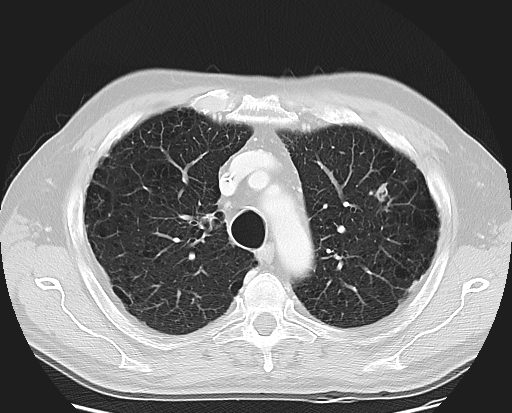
Chest CT with intravenous contrast, transverse slice, lung window.
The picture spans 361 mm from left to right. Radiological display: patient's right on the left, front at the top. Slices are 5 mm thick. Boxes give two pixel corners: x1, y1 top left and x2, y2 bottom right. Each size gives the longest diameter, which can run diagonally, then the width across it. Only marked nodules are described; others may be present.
On this image: Lesion in the left upper lobe, surrounded by aerated lung, about 14 x 8 mm. It lies within x1=376 y1=183 x2=387 y2=201.
IMPRESSION: Left upper lobe: lesion, 14 mm.